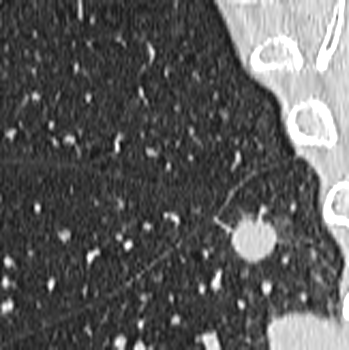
Thoracic CT, targeted sagittal reformat, lung window (level -450, width 1500 HU).
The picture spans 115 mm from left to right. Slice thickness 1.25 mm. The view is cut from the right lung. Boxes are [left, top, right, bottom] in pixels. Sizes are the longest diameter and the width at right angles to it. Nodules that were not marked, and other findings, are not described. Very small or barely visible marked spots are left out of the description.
There is a solid nodule in the right lung, measuring about 16 by 15 mm. It is dense throughout, with no ground-glass part. Location on the image: [232, 221, 275, 261].